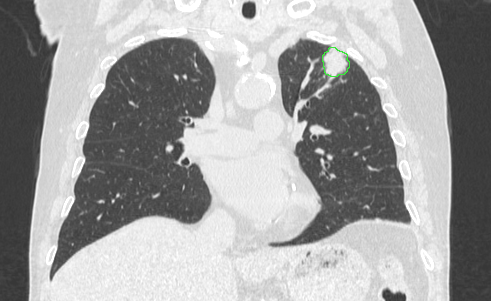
Thoracic CT, non-contrast, coronal reconstruction, lung window (level -600, width 1500 HU).
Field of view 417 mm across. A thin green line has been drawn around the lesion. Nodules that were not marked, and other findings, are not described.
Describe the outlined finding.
This plane shows a solid mass of about 24 by 23 mm in the left upper lung.